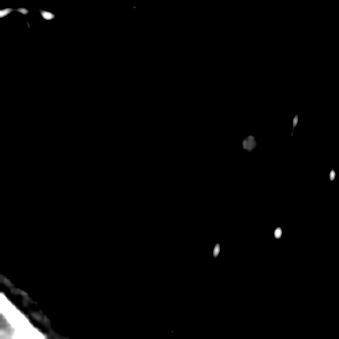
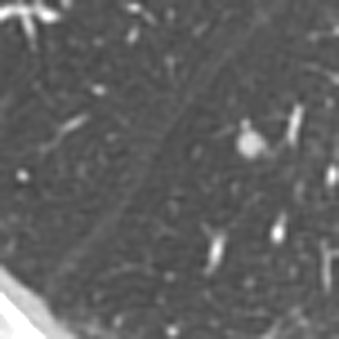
Thoracic CT, targeted axial image, mediastinal window, then lung window.
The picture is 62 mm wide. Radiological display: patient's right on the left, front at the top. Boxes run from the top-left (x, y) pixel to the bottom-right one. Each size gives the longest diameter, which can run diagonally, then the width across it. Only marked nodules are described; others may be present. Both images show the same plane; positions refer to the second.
Description: There is a nodule in the lung, surrounded by aerated lung, measuring about 5 mm. It lies within (241, 134) to (262, 160).
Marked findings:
Nodule in the lung, mean diameter 4 mm.